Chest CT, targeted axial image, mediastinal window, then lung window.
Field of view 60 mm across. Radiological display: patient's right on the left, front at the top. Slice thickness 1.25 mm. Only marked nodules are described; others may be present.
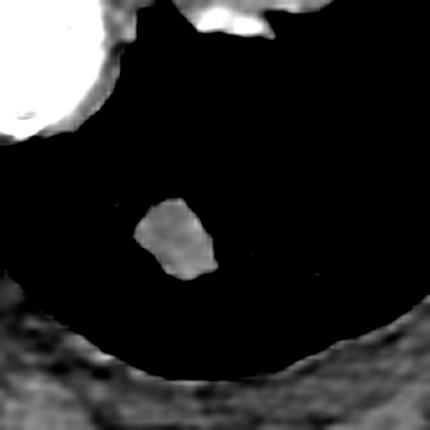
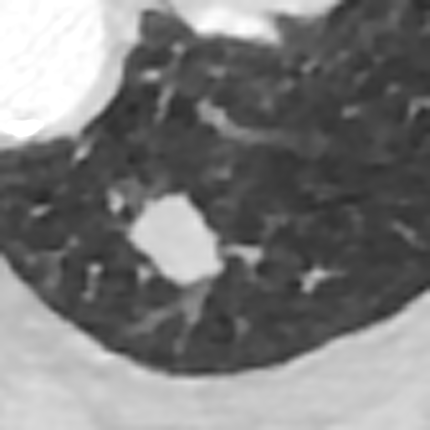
Solid nodule in the lung, about 13 by 12 mm. It is of soft-tissue attenuation, about 20 HU.